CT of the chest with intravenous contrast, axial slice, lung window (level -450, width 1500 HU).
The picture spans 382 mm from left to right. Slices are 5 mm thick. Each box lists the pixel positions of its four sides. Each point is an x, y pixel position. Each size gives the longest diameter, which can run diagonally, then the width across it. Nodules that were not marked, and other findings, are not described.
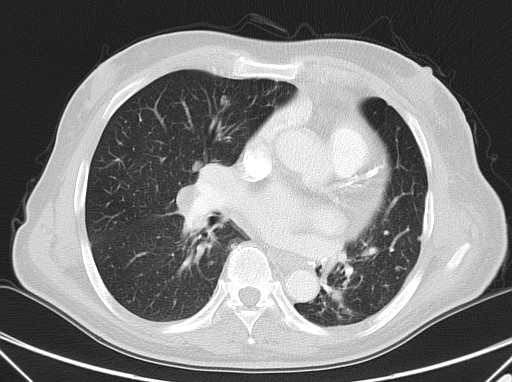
Findings: Four nodules are seen on this slice. (1) Lung nodule, 1.0 x 0.6 cm, in the right lung, within left=192, top=161, right=202, bottom=171. (2) Lung nodule, 0.9 x 0.7 cm, in the right lung, anterior, within left=220, top=95, right=228, bottom=106. (3) Lung nodule, 0.6 x 0.5 cm, in the left mid zone, posterior, peripheral, at (398, 268). (4) 0.4 x 0.3 cm lung nodule in the left mid zone, in contact with the chest wall pleura, at (419, 238).
Conclusion: Four pulmonary nodules in both lungs, the largest 1.0 cm on this slice.